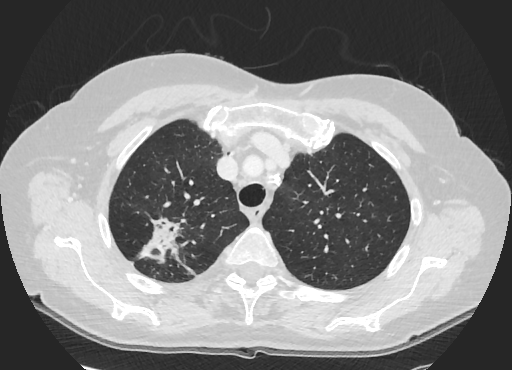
Thoracic CT, contrast-enhanced, axial slice, lung window (level -500, width 1500 HU).
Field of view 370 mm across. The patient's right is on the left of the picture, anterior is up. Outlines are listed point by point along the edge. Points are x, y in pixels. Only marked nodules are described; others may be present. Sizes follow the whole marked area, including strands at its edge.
Findings: There is a lobulated or irregular solid mass in the right upper zone, measuring about 40 x 38 mm. Its edge follows (149, 218) (153, 227) (152, 239) (142, 249) (140, 258) (164, 262) (166, 253) (170, 250) (172, 257) (180, 263) (176, 239) (180, 236) (179, 224) (170, 219).